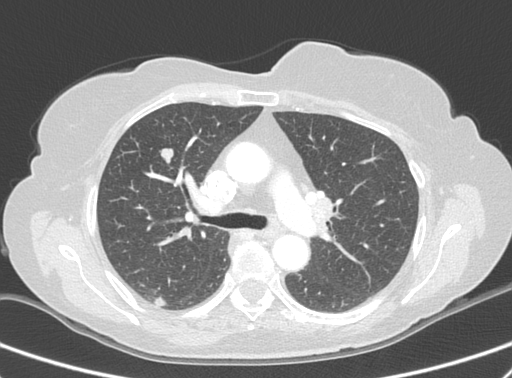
Chest CT, contrast-enhanced, an overview slice, then enlarged views.
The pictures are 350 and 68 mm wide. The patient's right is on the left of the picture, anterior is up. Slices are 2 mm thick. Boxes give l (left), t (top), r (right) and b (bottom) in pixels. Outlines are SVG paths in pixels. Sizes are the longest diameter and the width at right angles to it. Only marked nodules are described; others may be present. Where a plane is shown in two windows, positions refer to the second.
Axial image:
There are two pulmonary nodules on this slice. (1) 0.9 x 0.7 cm solid nodule in the right lung, posterior, within l=155, t=296, r=167, b=306. (2) 1.2 x 0.9 cm solid nodule in the right lung, anterior, away from the chest wall, within l=161, t=148, r=173, b=164.
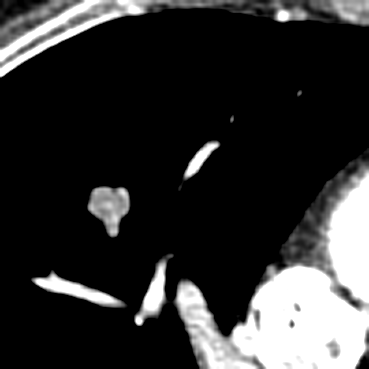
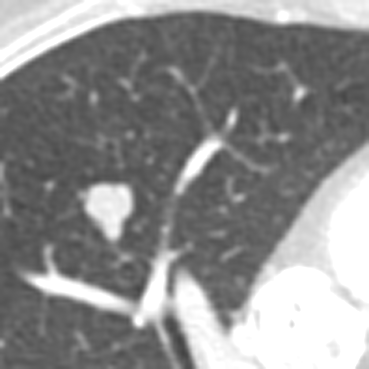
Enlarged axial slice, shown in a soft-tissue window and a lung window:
Solid nodule in the lung, away from the chest wall, about 1.2 x 0.9 cm. Its outline runs through M98 183L86 206L113 244L133 214V192L124 183Z.
Summary: Multiple pulmonary nodules in the right lung.